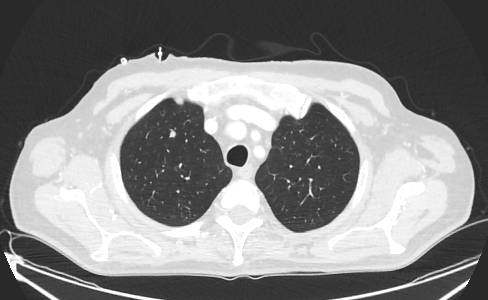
Thoracic CT, contrast-enhanced, axial slice, lung window (level -550, width 1400 HU).
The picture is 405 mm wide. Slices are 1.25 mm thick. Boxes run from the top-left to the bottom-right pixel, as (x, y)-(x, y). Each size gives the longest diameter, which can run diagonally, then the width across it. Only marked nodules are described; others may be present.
FINDINGS: There is a solid lung nodule in the right upper lobe, away from the chest wall, measuring about 6 mm. Position: (170, 131)-(176, 137).